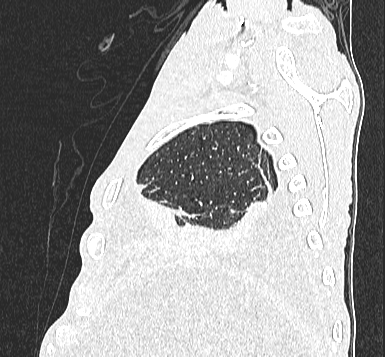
CT of the lungs, sagittal reformatted image, lung window settings.
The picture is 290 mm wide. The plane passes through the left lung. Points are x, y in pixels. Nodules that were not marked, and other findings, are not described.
A nodule is seen in the left lung, posteriorly; it measures about 3 mm on this plane. It lies at (232, 210).